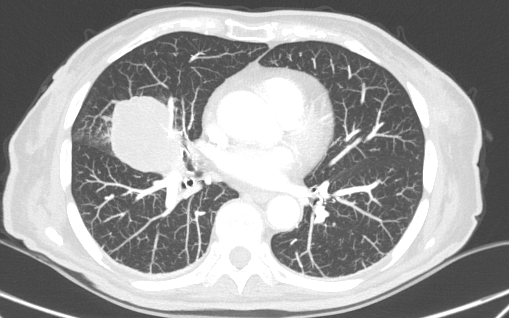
CT of the lungs with intravenous contrast, 9 mm axial MIP, lung window settings.
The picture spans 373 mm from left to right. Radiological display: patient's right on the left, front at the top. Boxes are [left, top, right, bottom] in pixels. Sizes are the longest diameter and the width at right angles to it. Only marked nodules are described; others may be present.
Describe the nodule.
A solid mass is seen in the right lung; it measures about 72 x 58 mm on this projection.
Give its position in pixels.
Its bounding box is [105, 95, 185, 176].